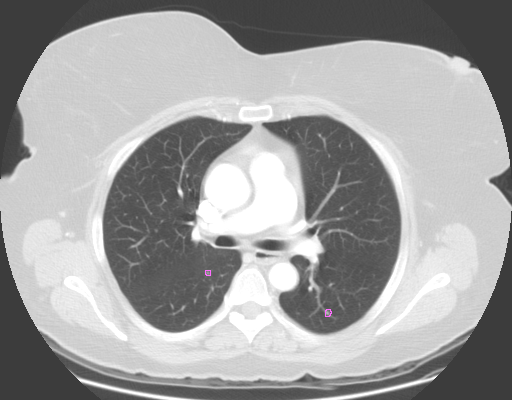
CT of the lungs, contrast-enhanced, axial image, lung window settings.
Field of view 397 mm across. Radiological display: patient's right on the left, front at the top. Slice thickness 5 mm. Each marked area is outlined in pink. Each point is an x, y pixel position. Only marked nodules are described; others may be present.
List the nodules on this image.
There are two pulmonary nodules on this slice. (1) 4 mm nodule in the right lung, posterior, away from the chest wall, at (207, 272). (2) 5 mm nodule in the left lung, posterior, at (328, 312).